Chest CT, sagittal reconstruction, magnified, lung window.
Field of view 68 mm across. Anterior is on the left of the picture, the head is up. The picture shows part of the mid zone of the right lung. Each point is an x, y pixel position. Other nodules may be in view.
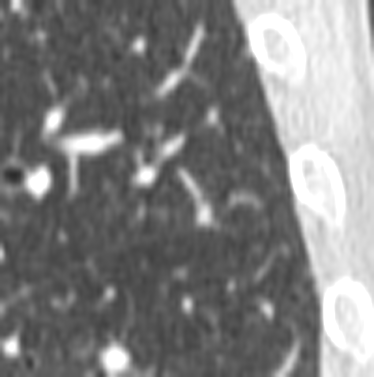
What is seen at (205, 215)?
Lung nodule in the right mid lung, about 4 mm.